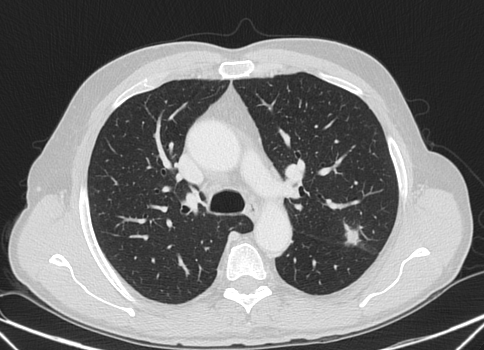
Thoracic CT, contrast-enhanced, transverse slice, lung window.
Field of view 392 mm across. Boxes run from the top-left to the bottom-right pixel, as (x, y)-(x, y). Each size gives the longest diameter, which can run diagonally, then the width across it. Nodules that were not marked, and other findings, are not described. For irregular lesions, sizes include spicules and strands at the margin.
- Findings: Cluster of touching nodules or irregular nodule in the left lung, posteriorly, about 2.0 x 1.5 cm.
- Position: (344, 224)-(361, 246).